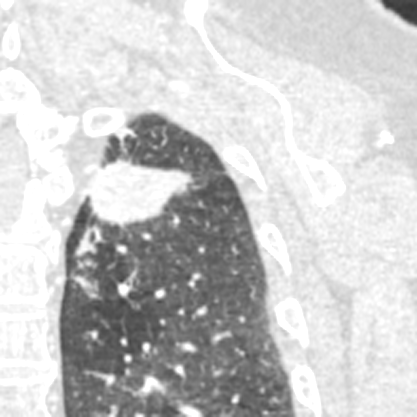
Chest CT, enlarged coronal reformat, lung window settings.
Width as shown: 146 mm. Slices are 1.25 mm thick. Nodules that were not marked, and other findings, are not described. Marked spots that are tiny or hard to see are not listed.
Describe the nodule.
This plane shows a solid mass of about 38 x 22 mm in the lung.